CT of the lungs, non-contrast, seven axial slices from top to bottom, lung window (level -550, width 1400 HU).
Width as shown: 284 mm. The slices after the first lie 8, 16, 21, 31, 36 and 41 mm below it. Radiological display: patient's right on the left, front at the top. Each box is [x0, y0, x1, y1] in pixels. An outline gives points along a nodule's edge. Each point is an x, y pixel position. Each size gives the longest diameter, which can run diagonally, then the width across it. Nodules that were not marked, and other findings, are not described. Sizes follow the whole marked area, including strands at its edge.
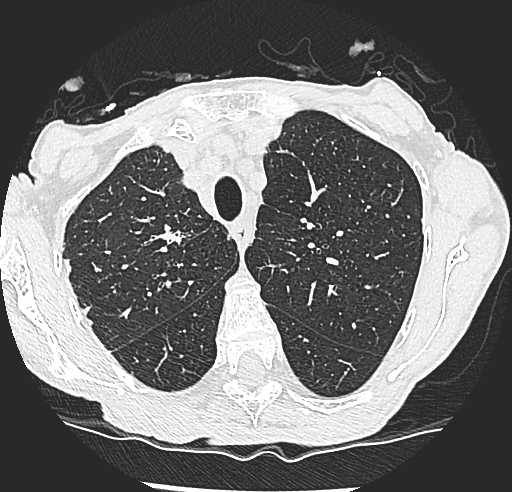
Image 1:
This slice shows at least three nodules. (1) 12 by 4 mm irregular nodule or cluster of touching nodules in the right lung, within [64, 258, 71, 279]. (2) 11 by 7 mm cluster of touching nodules or irregular nodule in the right lung, within [82, 305, 93, 325]. (3) Solid pulmonary nodule, 10 by 5 mm, in the right lung, away from the chest wall, outline 160,236 163,239 177,239 177,237 170,232 165,232.
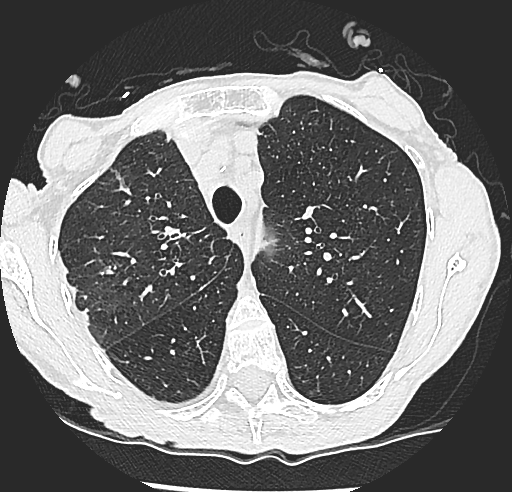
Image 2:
At least three nodules are seen on this slice. (1) Cluster of touching nodules or irregular nodule, 10 by 3 mm, in the right lung, against the costal pleura, within [62, 261, 68, 279]. (2) Irregular nodule or cluster of touching nodules, 14 by 4 mm, in the right lung, in contact with the chest wall pleura, outline 67,281 76,304 76,288. (3) 10 by 5 mm irregular nodule or cluster of touching nodules in the right lung, in contact with the chest wall pleura, within [79, 308, 89, 324].
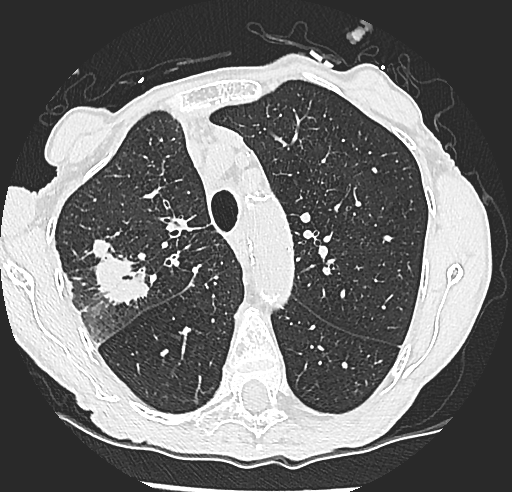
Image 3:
There is a group of merging nodules or irregular mass in the right lung, measuring about 42 by 28 mm. Its outline runs through 95,240 92,251 102,257 98,289 110,291 105,297 128,304 146,296 144,267 130,272 132,262 105,252 109,244.
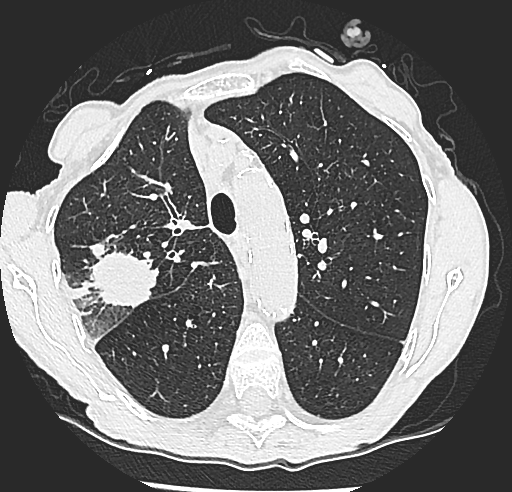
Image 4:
Irregular mass or group of merging nodules in the right lung, about 53 by 39 mm. It is of uniform soft-tissue density and hides the vessels within it. Outline: 62,273 70,299 90,294 92,286 106,303 133,308 149,299 157,274 130,254 102,258 101,242 90,247 99,261 90,282 75,287.
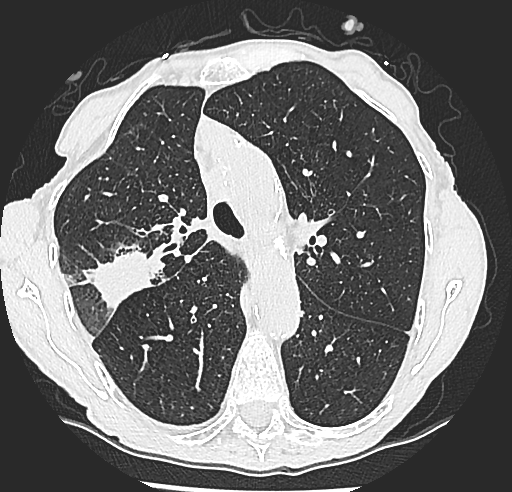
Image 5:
Group of merging nodules or irregular mass in the right lung, about 46 by 30 mm. Its edge follows 162,251 147,258 132,252 112,261 98,261 84,271 85,281 97,288 109,310 116,311 136,292 155,286 150,280 164,266.
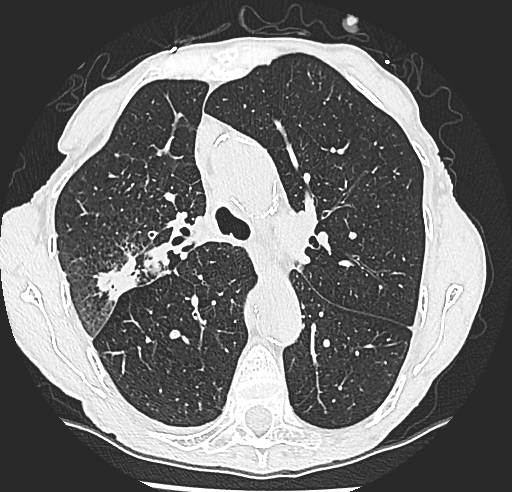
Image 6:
This slice shows at least two nodules. (1) Irregular nodule or cluster of touching nodules, 28 by 19 mm, in the right lung, outline 134,256 127,255 128,261 119,272 115,271 115,265 108,272 96,274 97,289 108,292 109,298 116,301 123,291 138,286 140,264 136,269. (2) Cluster of touching nodules or irregular nodule, 22 by 17 mm, in the right lung, outline 171,245 167,243 147,253 152,258 145,260 141,269 147,277 148,271 152,276 157,277 170,272 168,270 158,274 163,265 168,265 167,254.
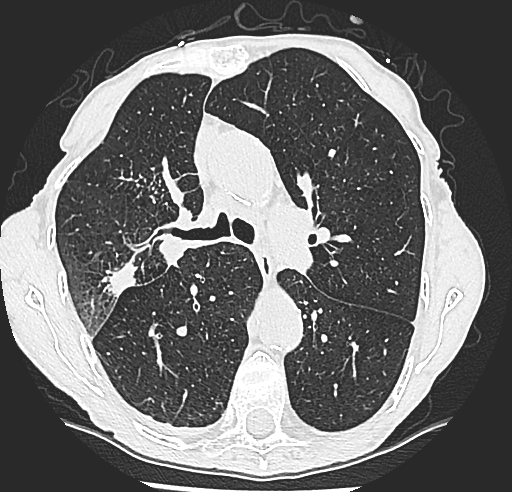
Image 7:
This slice shows an irregular nodule or cluster of touching nodules of about 25 by 14 mm in the right lung. Its edge follows 134,255 120,270 112,272 112,276 109,280 111,286 109,291 118,297 126,287 132,286 135,283 133,276 138,266 132,262 134,260.
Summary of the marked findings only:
Multiple pulmonary lesions in the right lung.